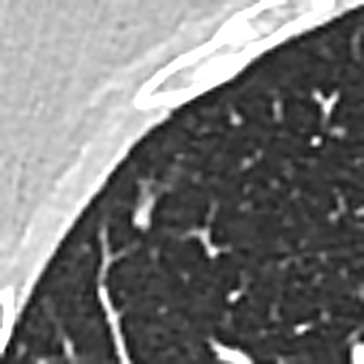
CT of the lungs, transverse slice, magnified, lung window.
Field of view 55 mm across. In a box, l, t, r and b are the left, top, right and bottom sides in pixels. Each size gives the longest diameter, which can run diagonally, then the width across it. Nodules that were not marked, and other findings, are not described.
Findings: A solid nodule is seen in the lung; it measures about 6 x 4 mm on this slice. Its bounding box is l=137, t=190, r=157, b=230.